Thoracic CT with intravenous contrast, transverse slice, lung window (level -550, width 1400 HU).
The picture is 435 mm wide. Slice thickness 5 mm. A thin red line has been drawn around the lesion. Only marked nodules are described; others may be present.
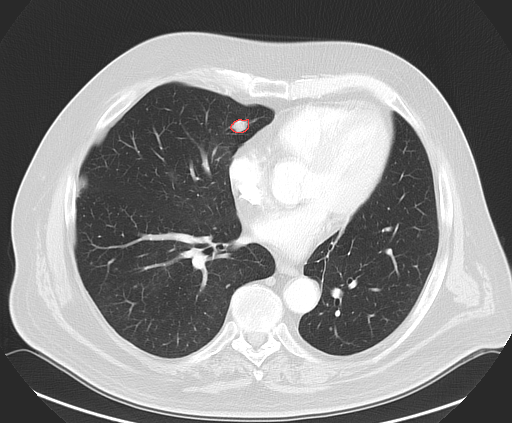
On this image: A nodule is seen in the right mid lung, anterior, away from the chest wall; it measures about 15 x 10 mm on this slice.
Impression: Right mid lung: nodule, 15 mm.